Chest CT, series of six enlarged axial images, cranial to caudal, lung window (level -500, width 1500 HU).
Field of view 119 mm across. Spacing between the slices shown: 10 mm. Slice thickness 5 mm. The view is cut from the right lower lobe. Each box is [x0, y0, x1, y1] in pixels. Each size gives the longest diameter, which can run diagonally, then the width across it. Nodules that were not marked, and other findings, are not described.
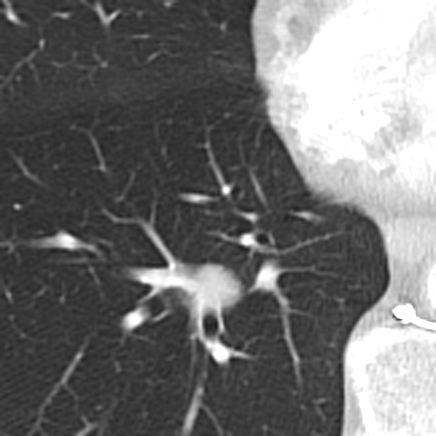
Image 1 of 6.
There is a solid mass in the right lower lobe, measuring about 15 by 13 mm. Location on the image: [191, 264, 246, 311].
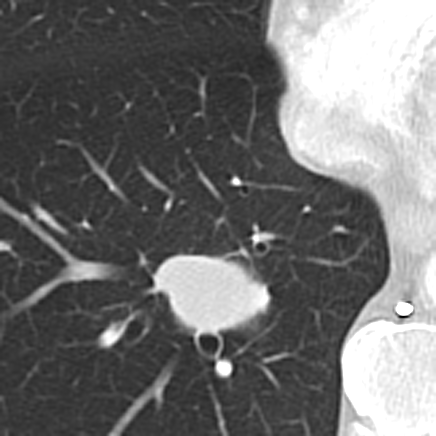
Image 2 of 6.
There is a solid mass in the right lower lobe, measuring about 31 by 21 mm. It lies within [156, 258, 265, 333].
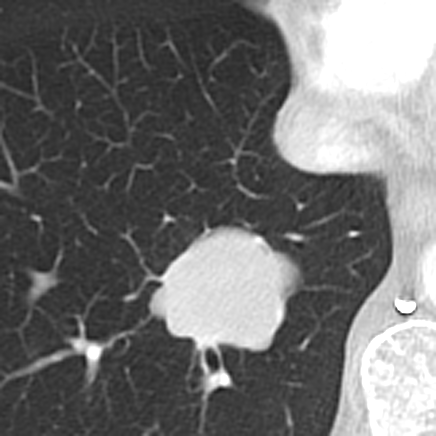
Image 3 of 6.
A solid mass is seen in the right lower lobe, away from the chest wall; it measures about 36 by 33 mm on this slice. It lies within [156, 234, 282, 349].
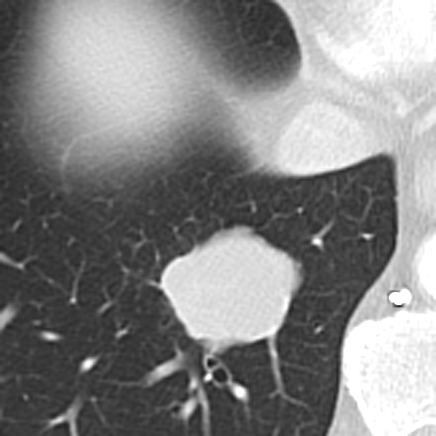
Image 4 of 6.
Solid mass in the right lower lobe, away from the chest wall, about 39 by 35 mm. Location on the image: [164, 223, 306, 354].
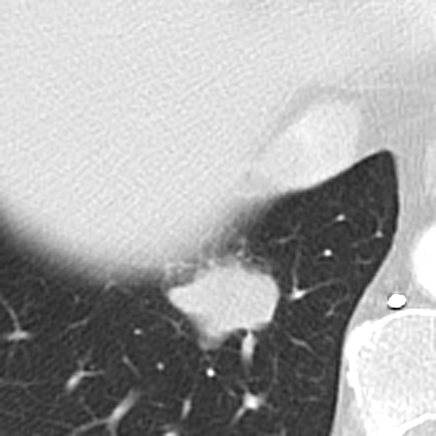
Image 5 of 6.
A solid mass is seen in the right lower lobe; it measures about 34 by 31 mm on this slice. It lies within [167, 237, 282, 357].
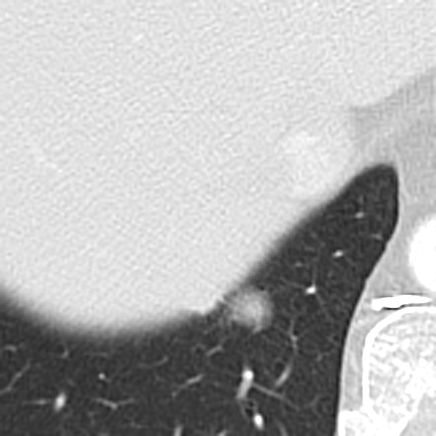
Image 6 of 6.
A solid mass is seen in the right lower lobe; it measures about 14 by 14 mm on this slice. Position: [226, 285, 276, 333].
Impression: Solid mass in the right lower lobe, up to 39 mm on these images.